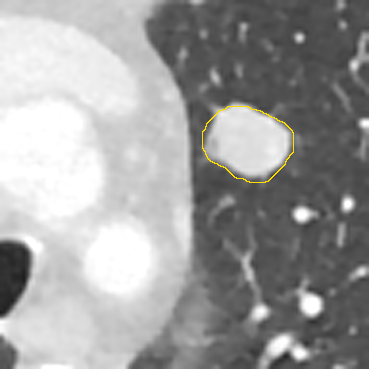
Chest CT, axial slice, magnified, lung window.
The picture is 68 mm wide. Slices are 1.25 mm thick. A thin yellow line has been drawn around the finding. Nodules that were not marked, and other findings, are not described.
Description: There is a solid nodule in the lung, measuring about 16 x 13 mm.
Summary: 16 mm solid nodule in the lung.